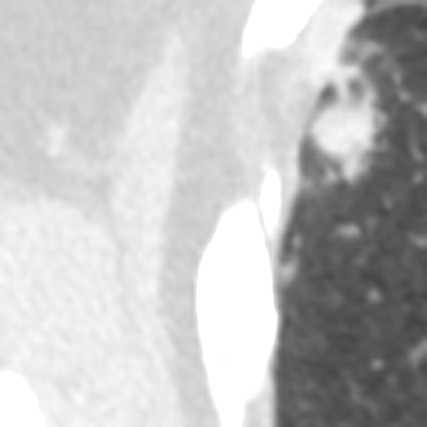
Chest CT, targeted axial slice, lung window (level -550, width 1400 HU).
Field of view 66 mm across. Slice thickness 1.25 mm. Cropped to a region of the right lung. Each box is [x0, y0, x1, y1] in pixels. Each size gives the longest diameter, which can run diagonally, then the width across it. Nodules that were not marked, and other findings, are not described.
There are two pulmonary nodules on this slice. (1) 0.5 x 0.3 cm nodule in the right lung, within [280, 258, 301, 283]. (2) Solid nodule, 1.5 x 1.1 cm, in the right lung, within [311, 89, 377, 186].